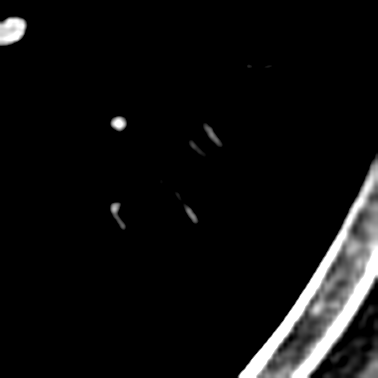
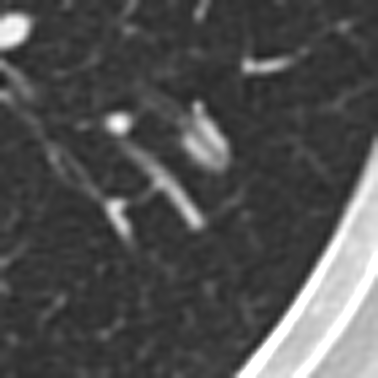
CT of the chest, magnified axial slice, mediastinal window, then lung window.
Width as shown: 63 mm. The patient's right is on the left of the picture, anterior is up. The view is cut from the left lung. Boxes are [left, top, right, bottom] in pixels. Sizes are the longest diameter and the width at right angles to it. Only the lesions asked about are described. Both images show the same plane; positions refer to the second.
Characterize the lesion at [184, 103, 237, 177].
Lung nodule in the left lung, surrounded by aerated lung, about 1.3 x 0.9 cm.